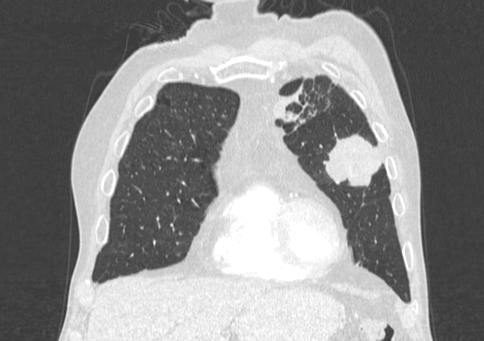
Thoracic CT with intravenous contrast, coronal reformat, lung window settings.
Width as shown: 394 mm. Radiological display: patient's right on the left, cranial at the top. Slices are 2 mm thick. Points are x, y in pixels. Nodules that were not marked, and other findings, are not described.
On this image: This plane shows a solid lung mass of about 47 by 42 mm in the left mid zone. It is of uniform soft-tissue density and hides the vessels within it. Position: (353, 159).
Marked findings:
Solid lung mass in the mid zone of the left lung, 47 mm.